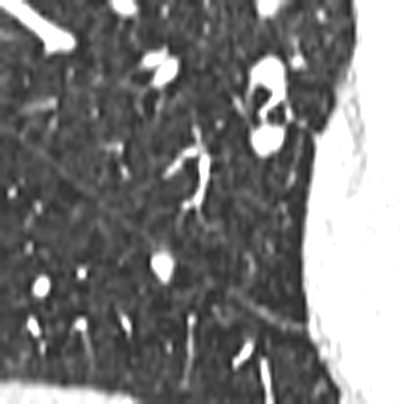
Thoracic CT, targeted coronal reformatted image, lung window.
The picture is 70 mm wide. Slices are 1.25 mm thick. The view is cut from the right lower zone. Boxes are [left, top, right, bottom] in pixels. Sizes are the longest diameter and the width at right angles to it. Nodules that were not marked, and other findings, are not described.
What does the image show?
This plane shows a nodule of about 4 mm in the lower zone of the right lung.
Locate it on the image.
Position: [154, 254, 174, 276].